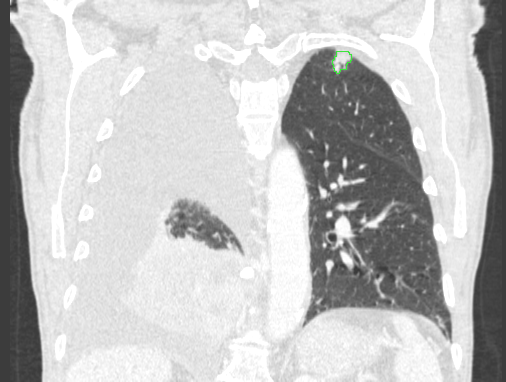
CT of the lungs, coronal reconstruction, lung window (level -600, width 1600 HU).
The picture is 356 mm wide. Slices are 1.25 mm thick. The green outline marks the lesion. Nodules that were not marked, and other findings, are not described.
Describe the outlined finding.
Solid nodule in the left lung, about 16 by 11 mm.
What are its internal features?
It is of uniform soft-tissue density and hides the vessels within it.